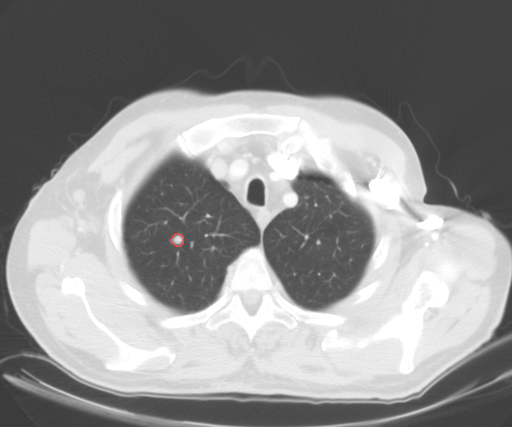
Chest CT, transverse slice, lung window (level -600, width 1600 HU).
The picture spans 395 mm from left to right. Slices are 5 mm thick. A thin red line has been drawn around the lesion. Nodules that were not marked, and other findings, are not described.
- Findings: This slice shows a nodule of about 0.9 x 0.8 cm in the right upper lobe, surrounded by aerated lung.
- Impression: Right upper lobe: nodule, 0.9 cm in average diameter.